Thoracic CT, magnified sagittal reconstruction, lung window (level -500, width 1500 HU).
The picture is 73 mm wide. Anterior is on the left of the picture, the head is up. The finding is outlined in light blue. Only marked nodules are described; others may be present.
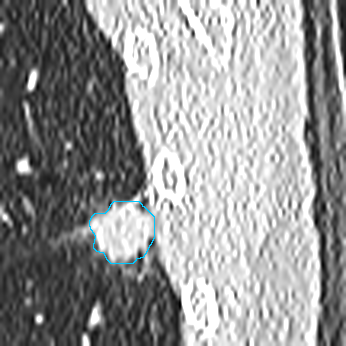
Solid nodule in the lung, about 14 x 13 mm. It is of uniform soft-tissue density and hides the vessels within it.